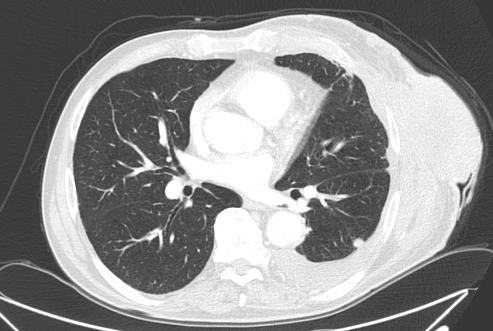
Thoracic CT, an overview slice, then enlarged views.
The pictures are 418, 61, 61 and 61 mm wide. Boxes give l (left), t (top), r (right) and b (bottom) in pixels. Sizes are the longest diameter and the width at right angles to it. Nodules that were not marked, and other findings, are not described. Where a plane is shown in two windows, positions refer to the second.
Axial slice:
Oval solid nodule in the left mid zone, posterior, against the costal pleura, about 12 by 8 mm. Its bounding box is l=353, t=238, r=365, b=247.
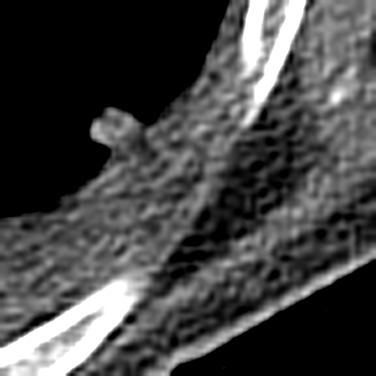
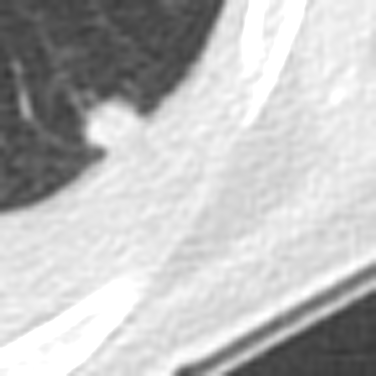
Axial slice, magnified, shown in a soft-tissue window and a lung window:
Oval solid nodule in the lung, against the costal pleura, about 12 by 8 mm. Its bounding box is l=84, t=99, r=150, b=150.
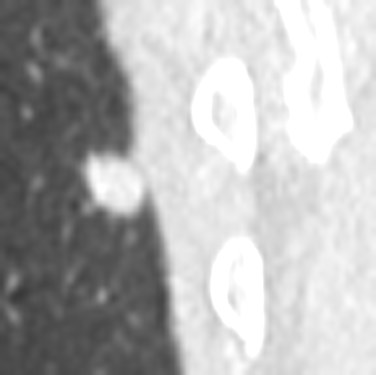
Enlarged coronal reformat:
This plane shows an ovoid solid nodule of about 13 by 9 mm in the lung. Its bounding box is l=85, t=154, r=145, b=214.
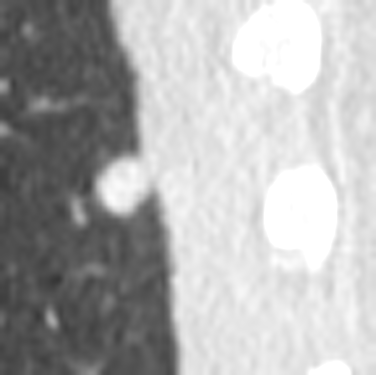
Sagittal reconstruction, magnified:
This plane shows a solid nodule of about 10 by 9 mm in the lung. It lies within l=99, t=154, r=150, b=214.
Conclusion: Solid nodule in the left mid lung. It measures 12 by 8 mm on its widest slice and 10 mm from top to bottom, volume about 500 mm³.